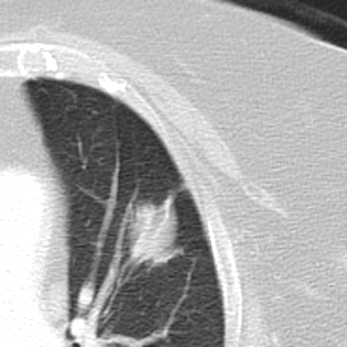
CT of the chest, transverse slice, magnified, lung window settings.
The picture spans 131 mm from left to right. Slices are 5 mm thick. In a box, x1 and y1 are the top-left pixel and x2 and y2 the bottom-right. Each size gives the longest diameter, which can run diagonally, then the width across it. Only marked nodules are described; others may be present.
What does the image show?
Solid nodule in the lung, about 20 by 17 mm.
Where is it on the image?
It lies within x1=133 y1=204 x2=175 y2=254.